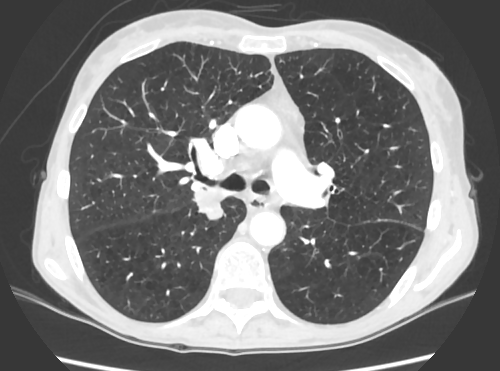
CT of the chest with intravenous contrast, an overview slice, then enlarged views.
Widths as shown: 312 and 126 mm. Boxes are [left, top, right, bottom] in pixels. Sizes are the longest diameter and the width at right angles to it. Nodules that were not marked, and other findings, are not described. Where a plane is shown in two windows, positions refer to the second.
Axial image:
There is a solid nodule in the right lung, measuring about 26 by 24 mm. Position: [192, 184, 228, 221].
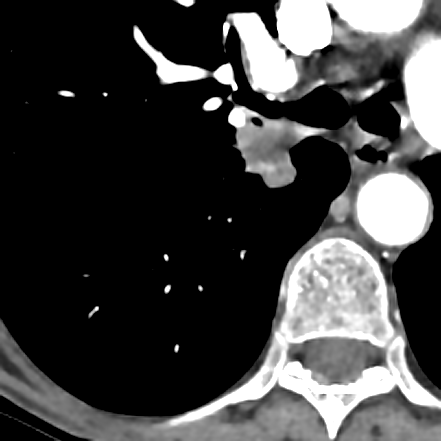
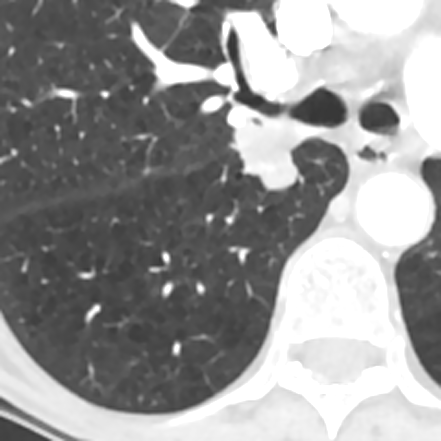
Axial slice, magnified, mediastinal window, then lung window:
There is a solid nodule in the lung, measuring about 26 by 24 mm. It is of soft-tissue attenuation, about 60 HU. Location on the image: [229, 111, 309, 193].
Impression: Solid nodule in the right lung, up to 26 mm on these images.